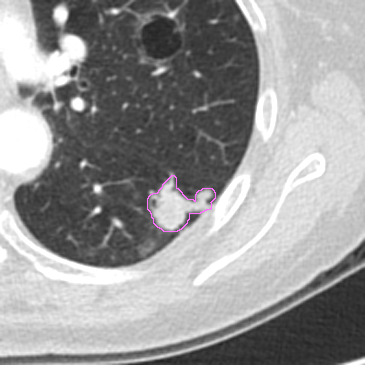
CT of the lungs, targeted axial image, lung window (level -500, width 1500 HU).
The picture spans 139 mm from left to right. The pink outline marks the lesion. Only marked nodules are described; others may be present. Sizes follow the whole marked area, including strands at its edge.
Findings: There is an irregularly shaped solid nodule in the lung, against the costal pleura, measuring about 2.5 x 2.0 cm. It is dense throughout, with no ground-glass part.
IMPRESSION: 2.5 cm solid nodule in the lung.